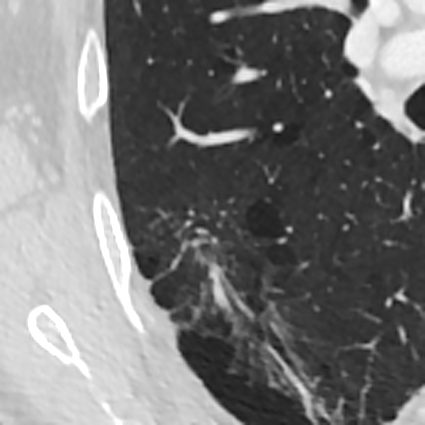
Thoracic CT, five enlarged axial slices from top to bottom, lung window.
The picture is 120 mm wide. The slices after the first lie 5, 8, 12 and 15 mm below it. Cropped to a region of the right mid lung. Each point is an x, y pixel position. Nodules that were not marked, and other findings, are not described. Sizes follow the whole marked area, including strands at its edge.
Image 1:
An irregular nodule or cluster of touching nodules is seen in the right mid zone; it measures about 1.4 x 0.5 cm on this slice.
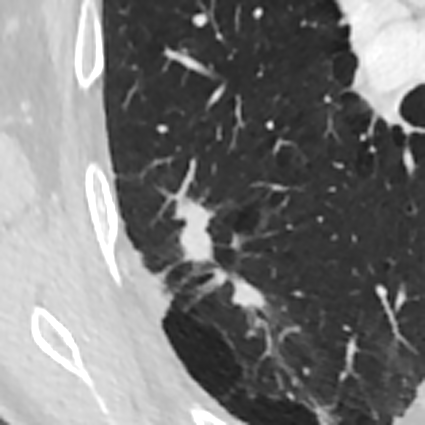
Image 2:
This slice shows two pulmonary nodules. (1) Solid nodule, 2.1 x 1.4 cm, in the right mid zone, peripheral, at (198, 248). (2) Solid nodule, 1.2 x 0.7 cm, in the right mid zone, close to the pleura, at (244, 294).
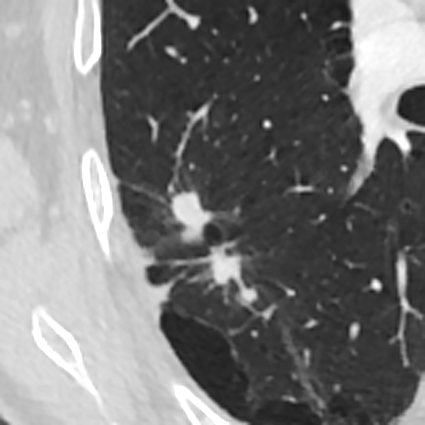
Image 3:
This slice shows three pulmonary nodules. (1) Solid nodule, 1.6 x 1.1 cm, in the right mid lung, peripheral, at (188, 208). (2) 1.3 x 1.1 cm solid nodule in the right mid lung, close to the pleura, at (225, 268). (3) 0.6 x 0.5 cm solid nodule in the mid zone of the right lung, close to the pleura, at (249, 295).
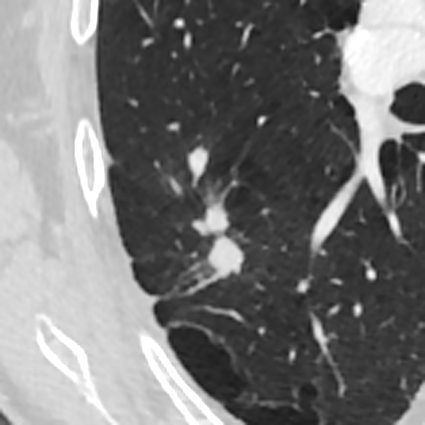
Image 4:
This slice shows at least two nodules. (1) 1.0 x 0.6 cm solid nodule in the mid zone of the right lung, at (198, 160). (2) Irregular nodule or cluster of touching nodules, 2.2 x 1.0 cm, in the right mid zone, at (226, 257).
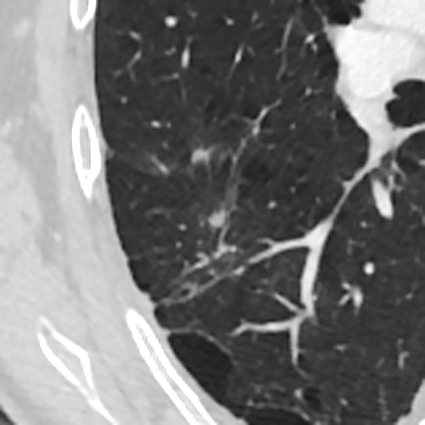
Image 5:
This slice shows a solid nodule of about 0.6 x 0.5 cm in the right mid zone. It lies at (217, 221).
Summary: These slices show multiple nodules in the right lung.